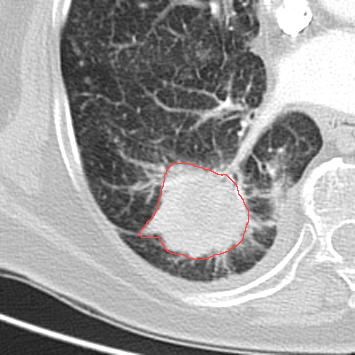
Chest CT, enlarged axial slice, lung window (level -450, width 1500 HU).
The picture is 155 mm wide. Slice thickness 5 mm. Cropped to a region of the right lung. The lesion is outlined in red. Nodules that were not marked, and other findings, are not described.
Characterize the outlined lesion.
There is a solid mass in the right lung, measuring about 47 x 42 mm.
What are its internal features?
It is dense throughout, with no ground-glass part.